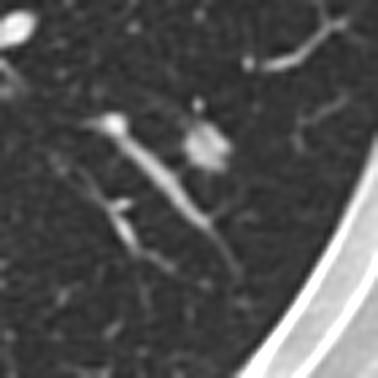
Chest CT, axial slice, magnified, lung window (level -450, width 1500 HU).
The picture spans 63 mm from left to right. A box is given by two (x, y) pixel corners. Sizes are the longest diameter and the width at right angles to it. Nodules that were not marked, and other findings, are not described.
{"findings": "A nodule is seen in the lung; it measures about 9 mm on this slice.", "position": "It lies within (184, 124)-(237, 172)."}